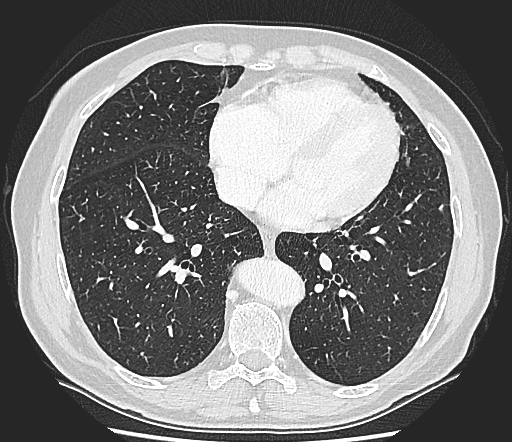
CT of the chest, contrast-enhanced, axial image, lung window.
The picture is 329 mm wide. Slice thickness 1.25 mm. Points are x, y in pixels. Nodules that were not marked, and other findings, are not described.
FINDINGS: There is a pulmonary nodule in the left lower zone, subpleural, measuring about 0.5 x 0.3 cm. It lies about 4 mm from the chest wall pleura. Location on the image: (441, 208).
IMPRESSION: Left lower lung: pulmonary nodule, 0.5 cm.